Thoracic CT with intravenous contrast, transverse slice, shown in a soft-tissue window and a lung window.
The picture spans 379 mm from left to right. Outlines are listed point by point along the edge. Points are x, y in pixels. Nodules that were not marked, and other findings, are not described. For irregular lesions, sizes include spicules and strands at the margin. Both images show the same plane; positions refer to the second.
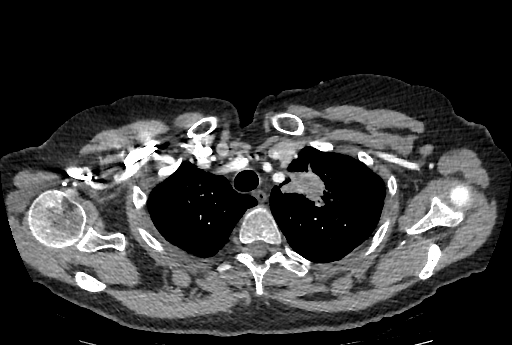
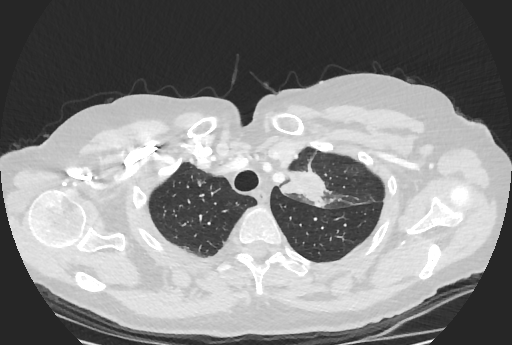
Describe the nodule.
There is an irregularly shaped solid mass in the left lung, measuring about 36 x 27 mm.
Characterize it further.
It is dense throughout, with no ground-glass part. It is of soft-tissue attenuation, about 60 HU.
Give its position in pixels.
Its outline runs through (288, 173) (291, 181) (281, 188) (282, 192) (303, 193) (307, 198) (314, 200) (315, 205) (324, 205) (320, 198) (323, 194) (324, 184) (316, 174) (309, 168) (307, 173).